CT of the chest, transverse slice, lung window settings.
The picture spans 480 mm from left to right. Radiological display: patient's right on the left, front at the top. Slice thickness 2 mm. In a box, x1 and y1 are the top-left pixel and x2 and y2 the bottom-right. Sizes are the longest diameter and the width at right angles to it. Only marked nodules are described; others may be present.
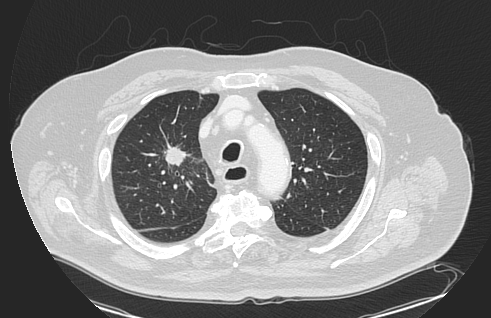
Description: A solid mass is seen in the right upper lung; it measures about 2.0 x 1.9 cm on this slice. Location on the image: x1=166 y1=147 x2=185 y2=165.